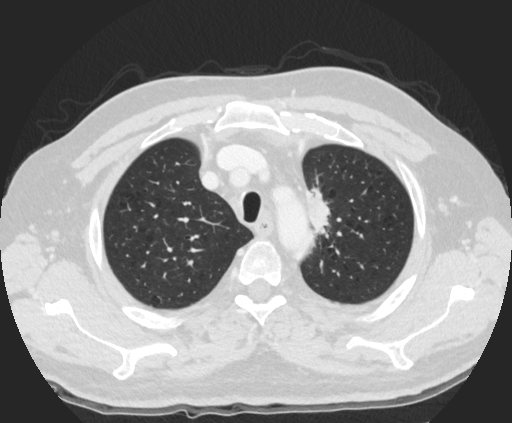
CT of the chest, axial image through the upper lungs, lung window.
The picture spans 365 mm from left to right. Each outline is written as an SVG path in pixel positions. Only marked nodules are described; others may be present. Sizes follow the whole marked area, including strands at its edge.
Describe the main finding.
This slice shows an irregular solid mass of about 3.2 x 1.5 cm in the left upper lobe, against the mediastinum or hilum.
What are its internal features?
It is dense throughout, with no ground-glass part.
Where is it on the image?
Its outline runs through M307 191L310 220L316 230L315 232H323L322 225L327 224L326 216L328 214V208L320 199L318 190H311L316 192L315 197Z.